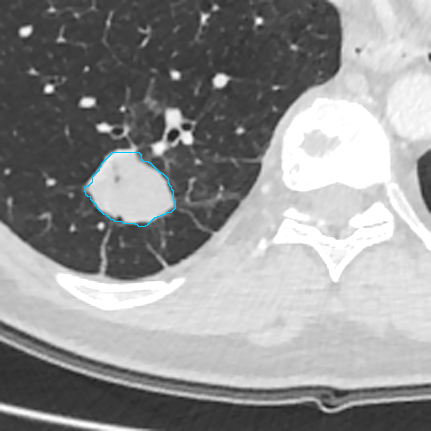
Thoracic CT, transverse slice, magnified, lung window.
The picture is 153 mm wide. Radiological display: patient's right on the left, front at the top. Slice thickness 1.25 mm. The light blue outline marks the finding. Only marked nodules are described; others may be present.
{"findings": "A solid mass is seen in the lung; it measures about 32 by 24 mm on this slice."}